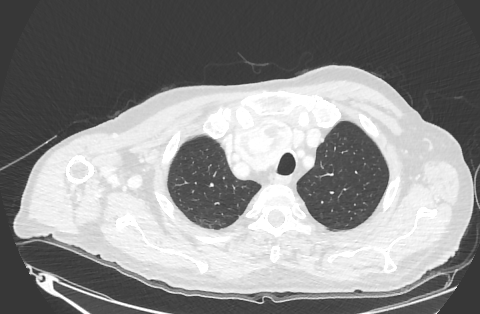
CT of the lungs, series of four axial images, cranial to caudal, lung window.
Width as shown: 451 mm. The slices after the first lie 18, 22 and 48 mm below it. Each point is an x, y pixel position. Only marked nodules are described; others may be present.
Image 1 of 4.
No nodule is recorded at this level.
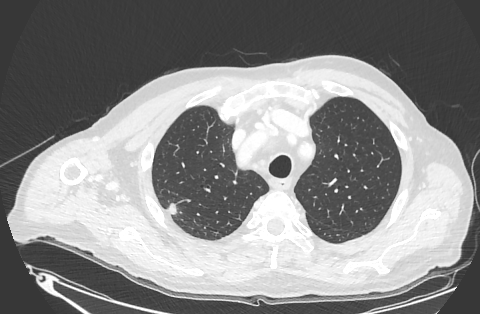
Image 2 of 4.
A solid pulmonary nodule is seen in the upper zone of the right lung, posterior, abutting the pleura; it measures about 10 x 8 mm on this slice. It is of uniform soft-tissue density and hides the vessels within it. Location on the image: (173, 209).
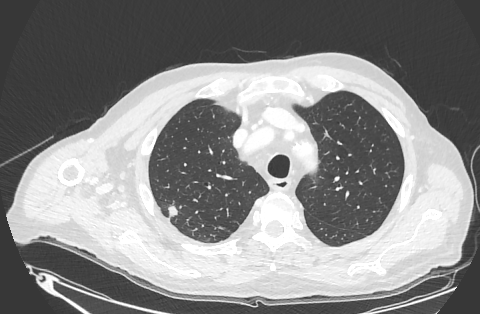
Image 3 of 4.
About 12 x 11 mm here. Position: (173, 211).
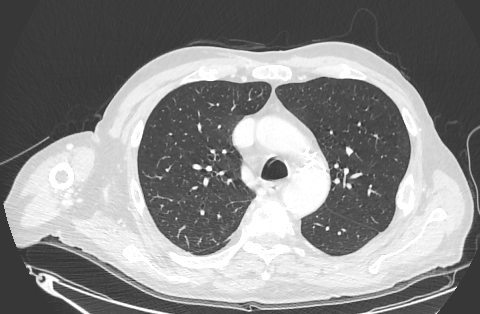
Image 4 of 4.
No marked nodule on this slice.
Summary: Solid pulmonary nodule in the right upper zone. It has a volume of about 600 mm³ and a craniocaudal extent of 9 mm.